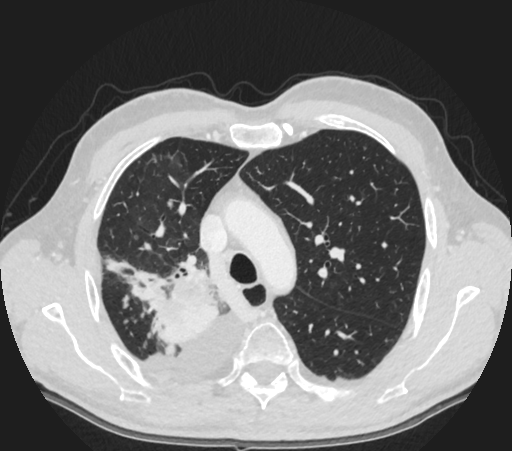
CT of the chest, six axial slices from top to bottom, lung window (level -450, width 1500 HU).
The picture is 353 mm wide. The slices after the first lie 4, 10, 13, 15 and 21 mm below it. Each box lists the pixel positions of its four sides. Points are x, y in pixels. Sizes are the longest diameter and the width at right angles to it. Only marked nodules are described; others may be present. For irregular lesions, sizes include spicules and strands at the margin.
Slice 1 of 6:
This slice shows at least three lesions. (1) Nodule, 4 mm, in the right upper zone, away from the chest wall, at (136, 236). (2) Nodule, 7 by 4 mm, in the right upper zone, surrounded by aerated lung, within left=144, top=243, right=151, bottom=250. (3) 84 by 63 mm irregular mass or group of merging nodules in the right upper zone, abutting the mediastinal or hilar structures, within left=108, top=262, right=218, bottom=354.
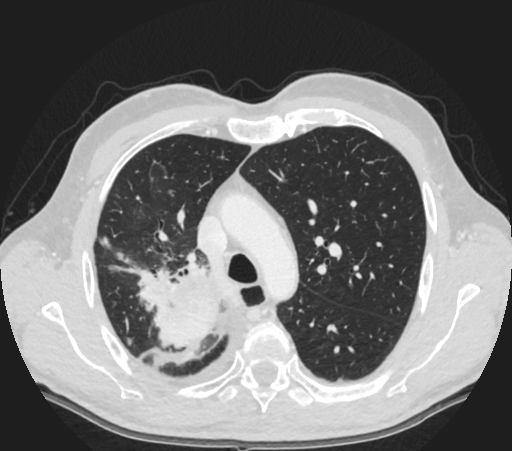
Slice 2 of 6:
Three lesions are seen on this slice. (1) 7 by 4 mm nodule in the right upper zone, subpleural, within left=103, top=238, right=109, bottom=247. (2) Nodule, 6 by 4 mm, in the upper zone of the right lung, posteriorly, at (130, 340). (3) Solid lung mass, 68 by 59 mm, in the upper zone of the right lung, against the mediastinum or hilum, within left=132, top=266, right=220, bottom=348.
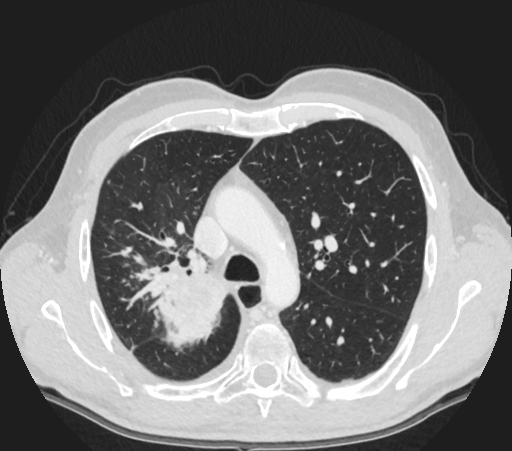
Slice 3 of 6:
There are two pulmonary lesions on this slice. (1) Solid lung mass, 58 by 51 mm, in the upper zone of the right lung, against the mediastinum or hilum, within left=151, top=265, right=225, bottom=347. (2) Nodule, 3 mm, in the right upper lung, at (194, 213).
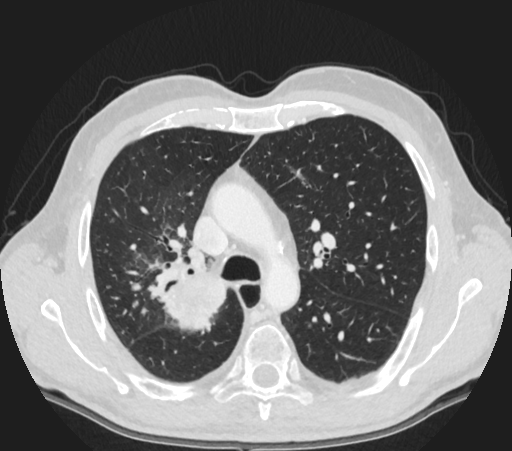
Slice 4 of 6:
There are three pulmonary lesions on this slice. (1) 5 by 3 mm solid nodule in the upper zone of the right lung, within left=132, top=302, right=138, bottom=307. (2) Nodule, 6 by 3 mm, in the right upper zone, posterior, surrounded by aerated lung, at (144, 310). (3) 50 by 46 mm solid lung mass in the upper zone of the right lung, within left=154, top=262, right=226, bottom=329.
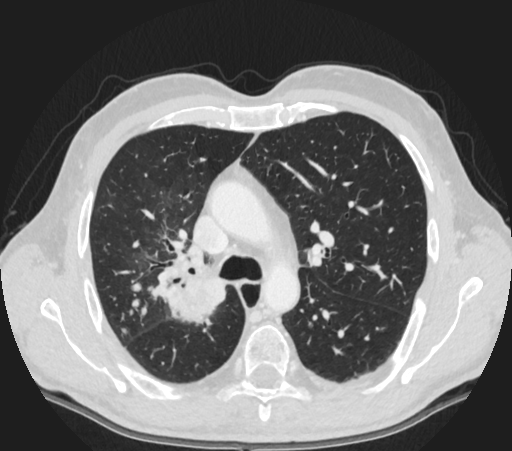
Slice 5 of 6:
There are three pulmonary lesions on this slice. (1) Solid nodule, 7 by 5 mm, in the upper zone of the right lung, surrounded by aerated lung, within left=132, top=298, right=140, bottom=307. (2) 4 mm nodule in the right upper zone, posteriorly, away from the chest wall, at (143, 312). (3) 50 by 48 mm solid lung mass in the right upper zone, within left=153, top=253, right=224, bottom=322.
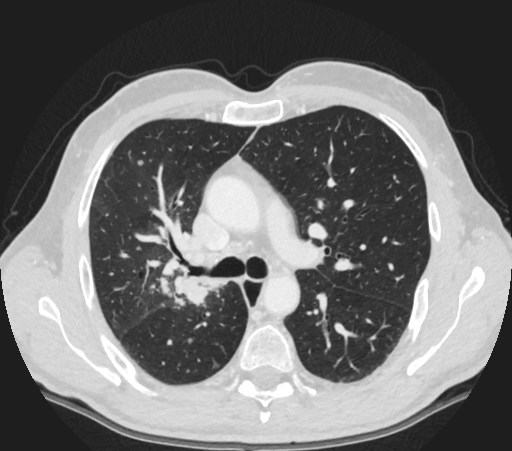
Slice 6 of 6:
At least two lesions are seen on this slice. (1) 5 mm nodule in the right lung, anteriorly, away from the chest wall, within left=137, top=160, right=143, bottom=165. (2) 32 by 20 mm irregular mass or group of merging nodules in the upper zone of the right lung, within left=177, top=278, right=222, bottom=303.
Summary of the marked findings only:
These slices show multiple lesions in the right lung.